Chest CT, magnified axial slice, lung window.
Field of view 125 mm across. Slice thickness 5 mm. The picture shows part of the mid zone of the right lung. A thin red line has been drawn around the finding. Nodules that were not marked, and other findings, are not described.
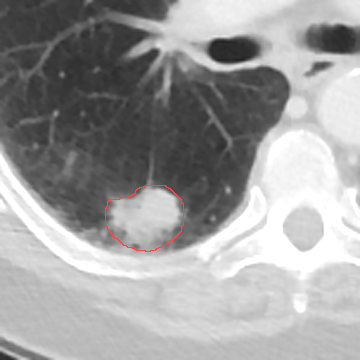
Description: Solid mass in the mid zone of the right lung, about 2.7 x 2.1 cm.